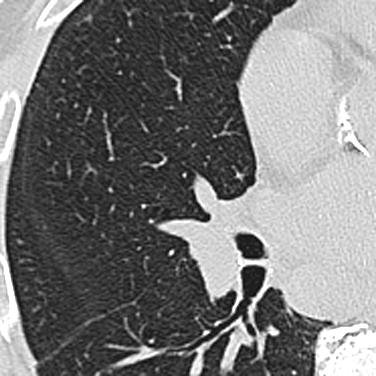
CT of the chest, series of six enlarged axial images, cranial to caudal, lung window.
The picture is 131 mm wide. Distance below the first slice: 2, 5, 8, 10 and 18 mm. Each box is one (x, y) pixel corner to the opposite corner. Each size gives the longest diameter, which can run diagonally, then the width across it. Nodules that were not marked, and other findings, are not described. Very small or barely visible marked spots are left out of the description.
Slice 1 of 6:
There is a solid mass in the lung, measuring about 2.4 x 1.6 cm. Position: (192, 232) to (238, 300).
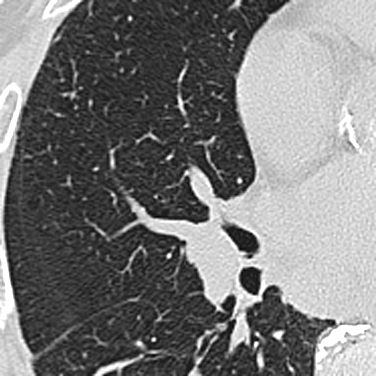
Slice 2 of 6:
This slice shows a solid mass of about 2.9 x 1.8 cm in the lung, against the mediastinum or hilum. It is of uniform soft-tissue density and hides the vessels within it. Its bounding box is (188, 224) to (238, 304).
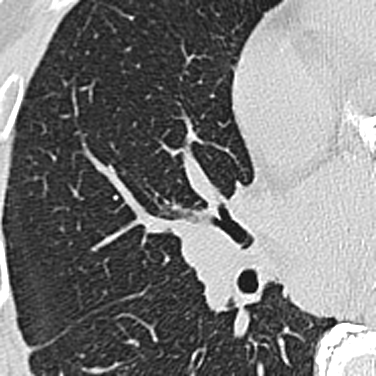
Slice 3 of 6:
Solid mass in the lung, abutting the mediastinal or hilar structures, about 3.0 x 2.0 cm. Position: (184, 226) to (242, 310).
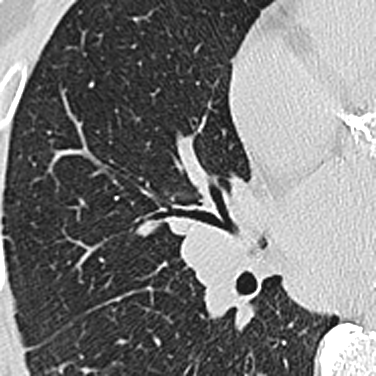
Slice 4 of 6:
A solid mass is seen in the lung, abutting the mediastinal or hilar structures; it measures about 2.4 x 2.0 cm on this slice. Location on the image: (184, 226) to (248, 293).
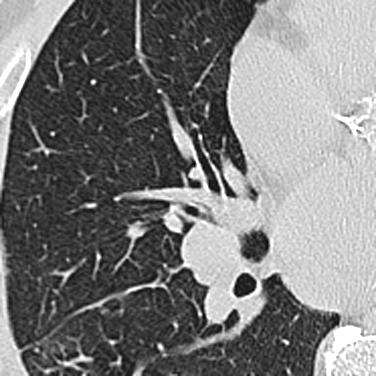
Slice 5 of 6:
A solid mass is seen in the lung, against the mediastinum or hilum; it measures about 2.2 x 2.0 cm on this slice. It lies within (184, 224) to (238, 286).
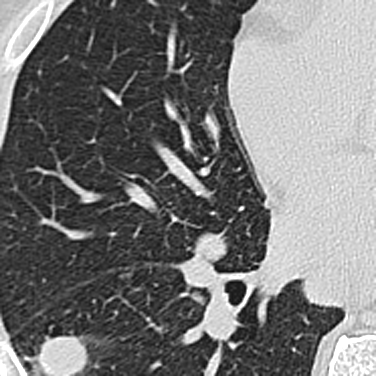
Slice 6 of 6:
Solid mass in the lung, about 1.2 x 1.0 cm. It is larger on the slices above. Location on the image: (194, 233) to (227, 265).
IMPRESSION: Solid mass in the lung. It has a volume of about 5.9 mL and a craniocaudal extent of 21 mm.